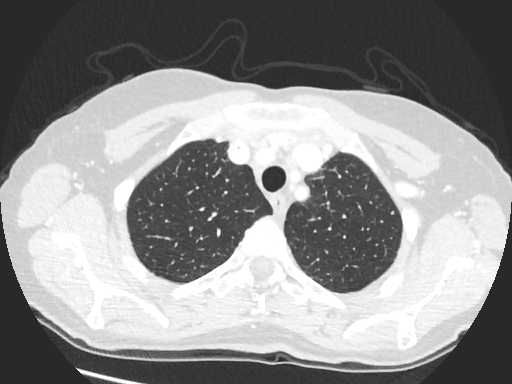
Chest CT with intravenous contrast, series of six axial images, cranial to caudal, lung window settings.
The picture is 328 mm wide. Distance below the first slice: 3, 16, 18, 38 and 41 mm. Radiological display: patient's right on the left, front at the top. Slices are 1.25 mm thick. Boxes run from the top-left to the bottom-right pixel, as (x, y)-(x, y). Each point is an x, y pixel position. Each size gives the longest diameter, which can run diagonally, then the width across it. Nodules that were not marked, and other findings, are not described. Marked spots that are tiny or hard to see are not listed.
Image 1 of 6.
This slice shows a nodule of about 3 mm in the left upper lung, peripheral. Distance to the pleura is about 2 mm. Position: (393, 213).
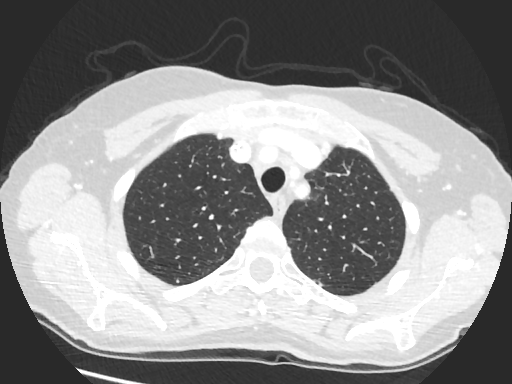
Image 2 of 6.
This slice shows a nodule of about 3 mm in the right upper lung, posterior, against the costal pleura. It lies at (178, 281).
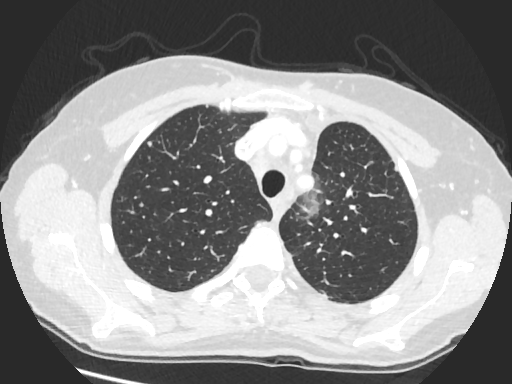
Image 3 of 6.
There are three pulmonary nodules on this slice. (1) Nodule, 3 mm, in the upper zone of the right lung, surrounded by aerated lung, at (142, 204). (2) Nodule, 4 mm, in the right upper zone, anteriorly, subpleural, at (150, 143). (3) Nodule, 3 mm, in the left upper lung, at (396, 169).
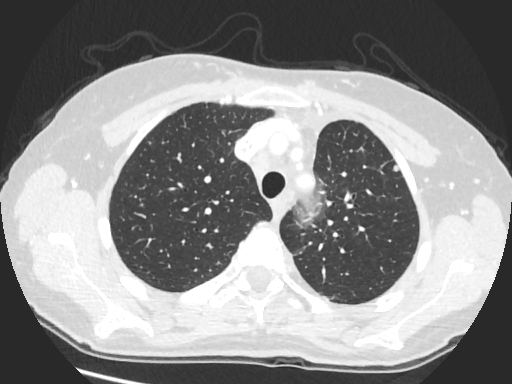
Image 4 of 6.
This slice shows at least two nodules. (1) 2 mm nodule in the right upper zone, anterior, at (150, 143). (2) Nodule, 4 mm, in the upper zone of the left lung, in contact with the chest wall pleura, within (393, 166)-(399, 171).
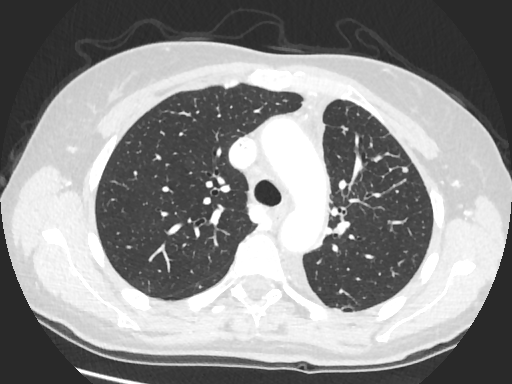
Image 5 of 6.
There is a nodule in the left upper lobe, peripheral, measuring about 4 mm. Position: (402, 167)-(408, 173).
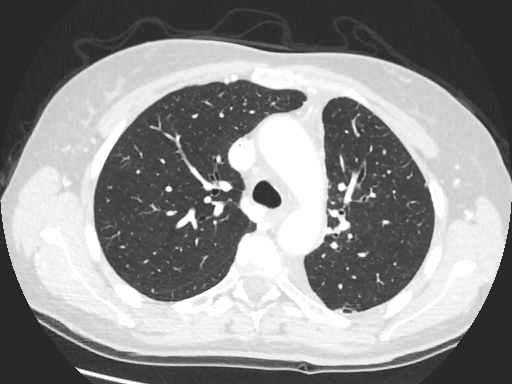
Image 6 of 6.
There is a nodule in the right upper zone, posterior, close to the pleura, measuring about 4 by 2 mm. It lies about 3 mm from the chest wall pleura. Position: (153, 290).
Conclusion: These slices show multiple nodules in both lungs.